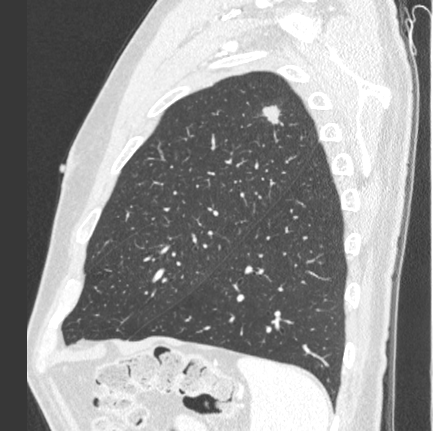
Chest CT, sagittal reformat, lung window.
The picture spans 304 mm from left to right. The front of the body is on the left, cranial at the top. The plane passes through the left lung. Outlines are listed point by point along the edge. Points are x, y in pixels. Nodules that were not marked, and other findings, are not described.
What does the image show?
There is a solid pulmonary nodule in the left upper lung, measuring about 1.6 x 1.2 cm.
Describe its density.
It is dense throughout, with no ground-glass part.
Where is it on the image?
Its edge follows 263,107 263,111 267,115 269,120 271,120 273,123 278,123 279,109 277,105.